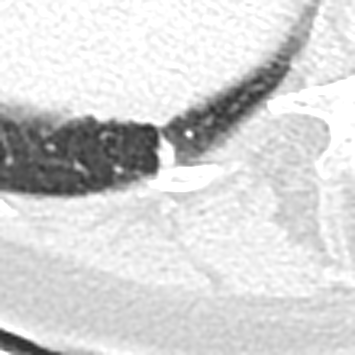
Thoracic CT, magnified axial slice, lung window.
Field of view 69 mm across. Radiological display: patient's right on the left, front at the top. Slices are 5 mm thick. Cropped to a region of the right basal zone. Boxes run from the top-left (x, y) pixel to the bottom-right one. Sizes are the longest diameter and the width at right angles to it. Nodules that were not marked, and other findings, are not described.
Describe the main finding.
Pulmonary nodule in the right basal zone, against the costal pleura, about 6 mm.
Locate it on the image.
Its bounding box is (158, 139) to (176, 167).